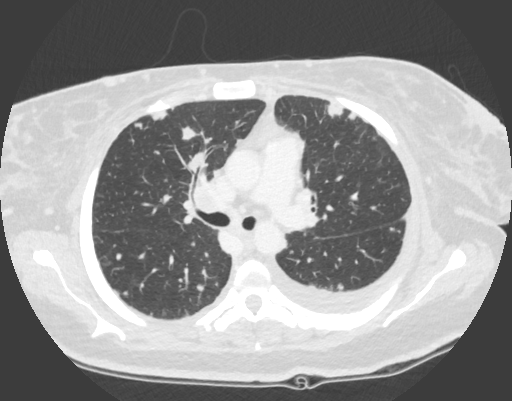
CT of the lungs with intravenous contrast, axial image, lung window settings.
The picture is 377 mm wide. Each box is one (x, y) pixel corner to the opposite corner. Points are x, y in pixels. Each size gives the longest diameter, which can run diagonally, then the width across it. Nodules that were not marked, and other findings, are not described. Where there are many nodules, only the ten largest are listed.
- Findings: 11 nodules are seen on this slice. (1) 6 x 4 mm nodule in the right lung, within (117, 255) to (123, 261). (2) Nodule, 4 mm, in the right mid zone, posterior, at (126, 292). (3) 13 x 8 mm nodule in the right lung, anteriorly, abutting the pleura, within (151, 111) to (168, 121). (4) Nodule, 11 x 5 mm, in the right lung, surrounded by aerated lung, within (161, 195) to (172, 206). (5) 12 x 11 mm nodule in the right mid lung, anterior, away from the chest wall, within (181, 127) to (196, 141). (6) 18 x 11 mm nodule in the right lung, anteriorly, within (187, 152) to (205, 174). (7) 7 x 5 mm nodule in the right mid lung, posteriorly, within (197, 284) to (204, 291). (8) 12 x 10 mm solid nodule in the left mid zone, anterior, within (328, 103) to (342, 116). (9) Nodule, 7 mm, in the mid zone of the left lung, posterior, within (336, 283) to (345, 290). (10) Nodule, 5 x 3 mm, in the left lung, in contact with the chest wall pleura, within (396, 230) to (402, 233).
- Impression: 11 pulmonary nodules in both lungs, the largest 18 mm on this slice.